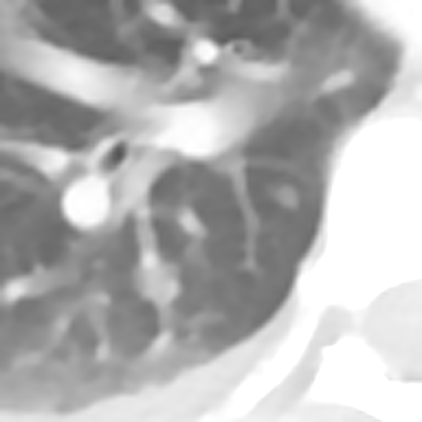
Chest CT, magnified axial slice, lung window.
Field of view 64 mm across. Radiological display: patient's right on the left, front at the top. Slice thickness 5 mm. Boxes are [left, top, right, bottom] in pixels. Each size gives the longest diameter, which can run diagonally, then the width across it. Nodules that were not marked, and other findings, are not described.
FINDINGS: This slice shows two pulmonary nodules. (1) 9 by 7 mm nodule, peripheral, within [136, 255, 179, 307]. (2) Nodule, 5 mm, within [277, 185, 302, 210].
Summary: Two pulmonary nodules, the largest 9 mm on this slice.